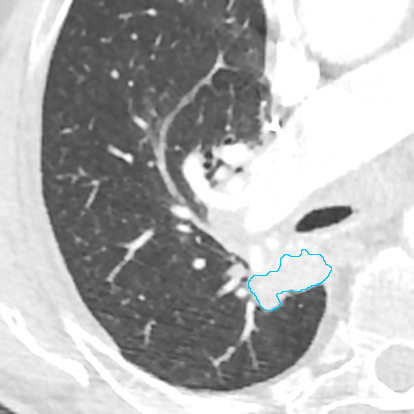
CT of the chest, magnified axial slice, lung window (level -600, width 1600 HU).
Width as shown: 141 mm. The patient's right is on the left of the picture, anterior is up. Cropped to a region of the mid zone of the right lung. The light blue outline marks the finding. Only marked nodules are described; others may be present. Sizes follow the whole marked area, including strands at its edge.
Solid lung mass in the right mid lung, about 28 by 17 mm.